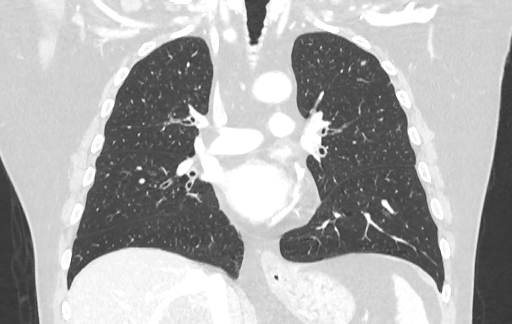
CT of the chest, coronal reconstruction, lung window.
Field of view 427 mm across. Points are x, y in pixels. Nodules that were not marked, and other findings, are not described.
This plane shows a nodule of about 0.6 x 0.5 cm in the left upper lobe. Position: (363, 63).